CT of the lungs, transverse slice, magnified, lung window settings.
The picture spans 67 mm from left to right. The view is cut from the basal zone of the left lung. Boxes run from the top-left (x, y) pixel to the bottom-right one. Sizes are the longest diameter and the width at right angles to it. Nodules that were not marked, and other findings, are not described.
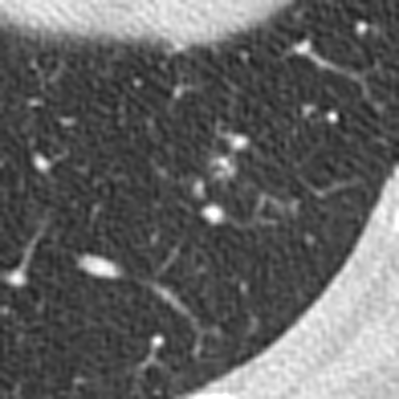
Lung nodule in the left basal lung, about 5 mm. Location on the image: (213, 159) to (239, 182).